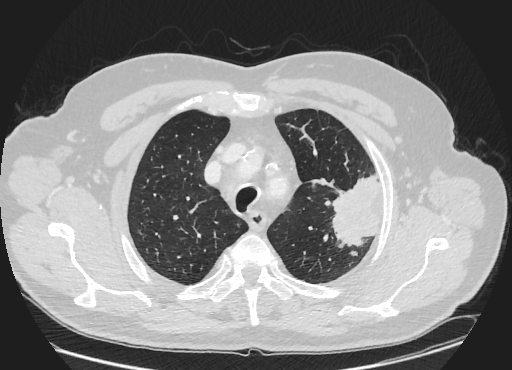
Chest CT, contrast-enhanced, whole-chest slice followed by magnified views.
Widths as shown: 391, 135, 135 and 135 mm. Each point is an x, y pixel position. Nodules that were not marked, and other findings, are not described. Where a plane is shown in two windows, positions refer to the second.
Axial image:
A solid mass is seen in the left upper lobe, abutting the pleura; it measures about 64 x 42 mm on this slice. Position: (359, 212).
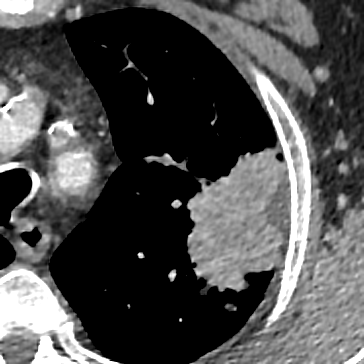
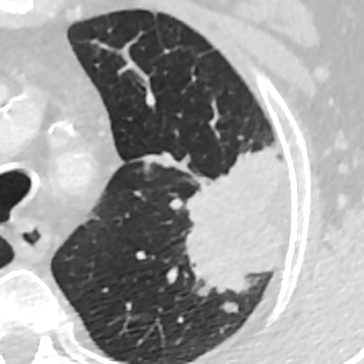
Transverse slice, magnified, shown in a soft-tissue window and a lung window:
The mass measures about 64 x 42 mm here. On the soft-tissue window it remains visible, about 60 HU.
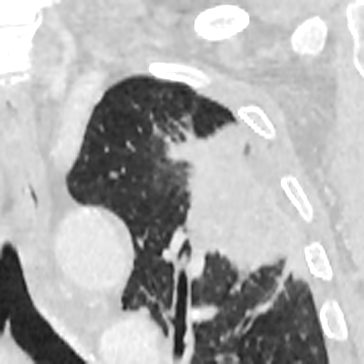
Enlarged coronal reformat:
The mass measures about 80 x 46 mm here.
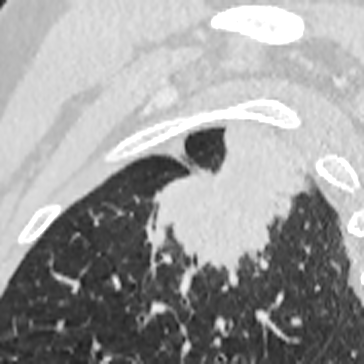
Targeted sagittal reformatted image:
The mass measures about 64 x 50 mm here.
Summary: Solid mass in the left upper lobe. It is 64 x 42 mm at its widest and spans 72 mm craniocaudally.